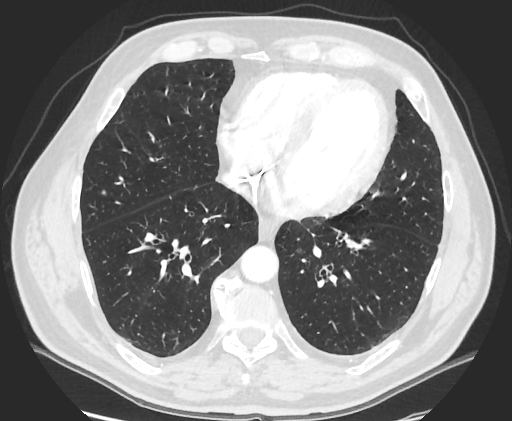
Thoracic CT with intravenous contrast, transverse slice, lung window.
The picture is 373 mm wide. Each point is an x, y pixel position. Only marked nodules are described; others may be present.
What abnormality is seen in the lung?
This slice shows a nodule of about 0.4 x 0.4 cm in the right lower lung.
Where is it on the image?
Location on the image: (104, 192).